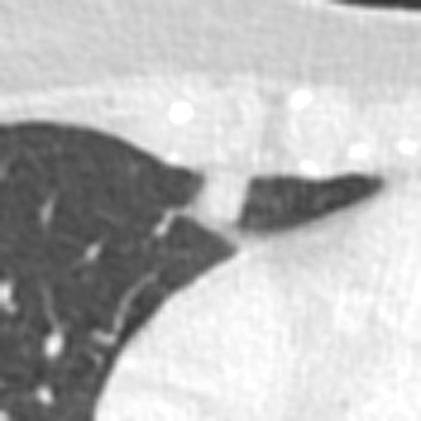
CT of the chest, series of four enlarged axial images, cranial to caudal, lung window settings.
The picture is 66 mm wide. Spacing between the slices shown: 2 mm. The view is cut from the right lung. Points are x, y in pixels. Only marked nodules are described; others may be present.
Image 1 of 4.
A solid nodule is seen in the right lung; it measures about 11 by 8 mm on this slice.
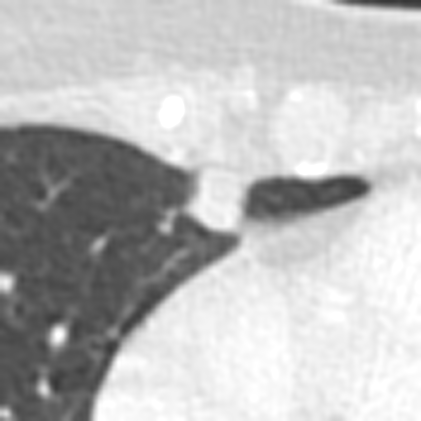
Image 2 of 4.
This slice shows a solid nodule of about 13 by 10 mm in the right lung.
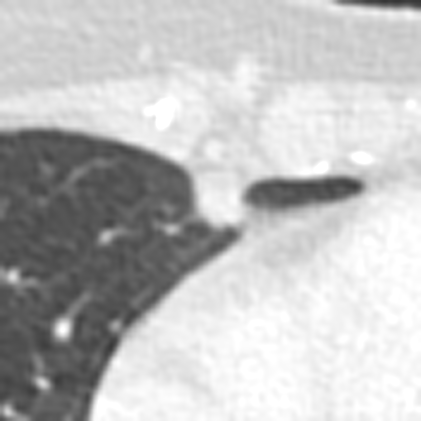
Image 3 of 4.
There is a solid nodule in the right lung, measuring about 11 by 9 mm.
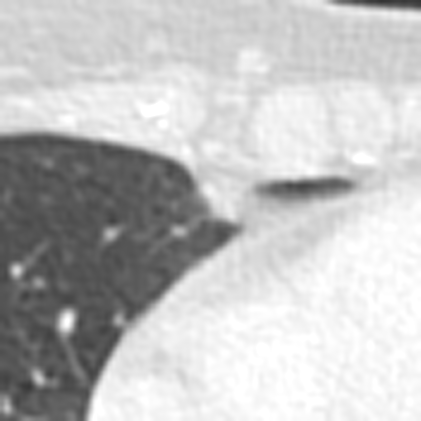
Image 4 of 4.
There is a solid nodule in the right lung, measuring about 9 by 7 mm. It lies at (229, 197).
Summary: Solid nodule in the right lung. It is 13 by 10 mm at its widest and spans 10 mm craniocaudally.